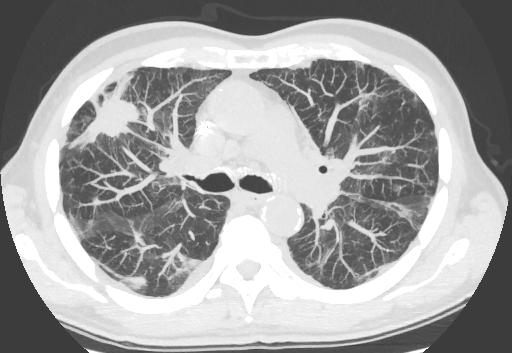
CT of the chest, non-contrast, 9 mm axial MIP, lung window settings.
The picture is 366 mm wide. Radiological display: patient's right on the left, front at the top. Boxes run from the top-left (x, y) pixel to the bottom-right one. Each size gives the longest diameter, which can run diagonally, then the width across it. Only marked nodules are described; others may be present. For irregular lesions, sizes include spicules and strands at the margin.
Description: There is an irregularly shaped solid mass in the right lung, anterior, measuring about 4.5 x 3.5 cm. Location on the image: (83, 87) to (140, 144).
Conclusion: Solid mass in the right lung, 4.5 cm.